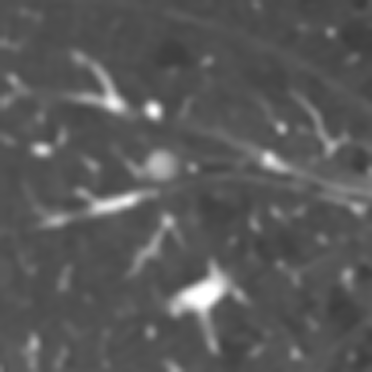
Thoracic CT, magnified transverse slice, lung window.
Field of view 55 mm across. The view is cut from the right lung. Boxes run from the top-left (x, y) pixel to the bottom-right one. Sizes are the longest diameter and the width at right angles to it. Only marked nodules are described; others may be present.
Description: Solid lung nodule in the right lung, about 5 mm. Position: (147, 151) to (179, 183).